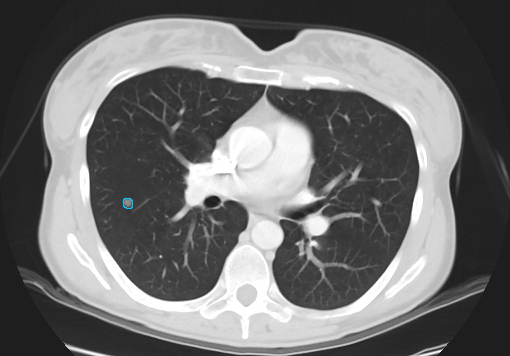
CT of the chest, contrast-enhanced, axial image through the mid lungs, lung window.
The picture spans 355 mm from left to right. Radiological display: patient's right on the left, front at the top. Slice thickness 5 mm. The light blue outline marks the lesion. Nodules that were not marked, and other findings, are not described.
On this image: A lung nodule is seen in the mid zone of the right lung, surrounded by aerated lung; it measures about 0.7 x 0.6 cm on this slice.
Impression: Lung nodule in the mid zone of the right lung, 0.6 cm in average diameter.